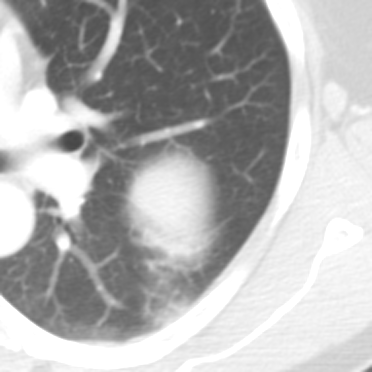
Thoracic CT, four magnified axial slices from top to bottom, lung window settings.
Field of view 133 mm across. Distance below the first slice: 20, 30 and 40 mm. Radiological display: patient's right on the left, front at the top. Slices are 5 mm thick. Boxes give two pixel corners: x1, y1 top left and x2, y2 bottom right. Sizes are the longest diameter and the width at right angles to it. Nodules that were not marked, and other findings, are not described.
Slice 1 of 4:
A solid mass is seen in the lung; it measures about 44 by 37 mm on this slice. It is of uniform soft-tissue density and hides the vessels within it. It lies within x1=123 y1=150 x2=217 y2=272.
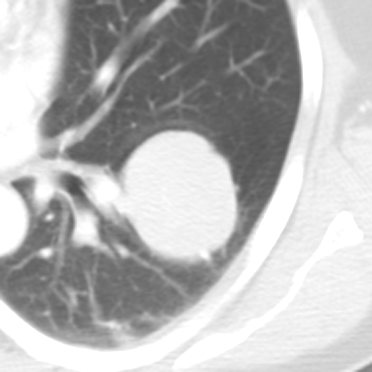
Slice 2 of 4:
A solid mass is seen in the lung; it measures about 49 by 44 mm on this slice. Its bounding box is x1=119 y1=132 x2=237 y2=266.
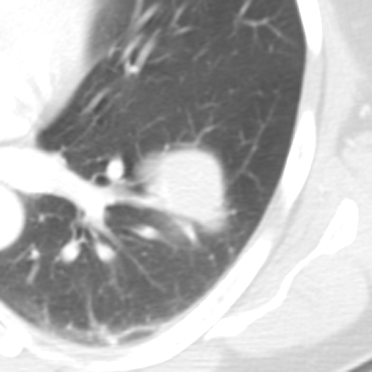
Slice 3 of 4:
This slice shows a solid mass of about 39 by 28 mm in the lung. It lies within x1=136 y1=146 x2=227 y2=233.
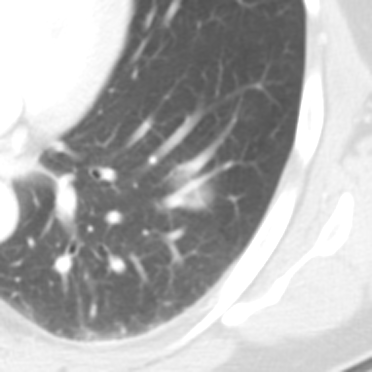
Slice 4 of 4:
There is a solid mass in the lung, measuring about 16 by 12 mm. It lies within x1=175 y1=175 x2=213 y2=213.
Impression: Solid mass in the lung, up to 49 mm on these images.